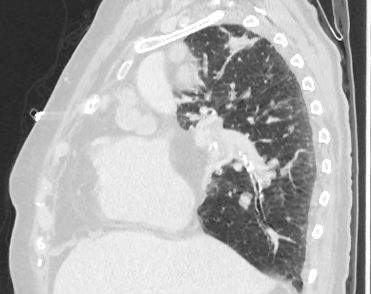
Thoracic CT, contrast-enhanced, sagittal reconstruction, lung window.
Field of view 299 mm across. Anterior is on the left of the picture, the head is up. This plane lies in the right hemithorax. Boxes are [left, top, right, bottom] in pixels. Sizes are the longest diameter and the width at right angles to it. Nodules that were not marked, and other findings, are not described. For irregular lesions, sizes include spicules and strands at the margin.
Findings: Solid pulmonary nodule in the right apical lung, about 28 by 16 mm. It is dense throughout, with no ground-glass part. Position: [225, 37, 258, 56].